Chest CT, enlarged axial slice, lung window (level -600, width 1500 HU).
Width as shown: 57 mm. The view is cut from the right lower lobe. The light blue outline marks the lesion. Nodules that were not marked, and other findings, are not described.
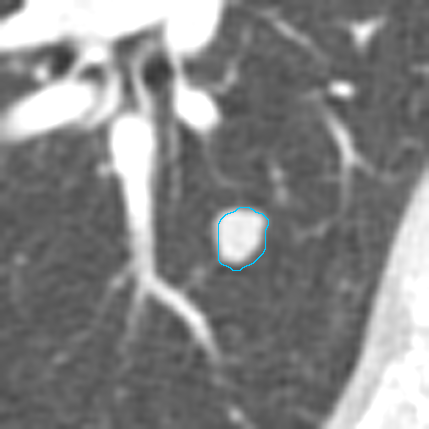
There is a solid nodule in the right lower lobe, away from the chest wall, measuring about 0.8 x 0.7 cm.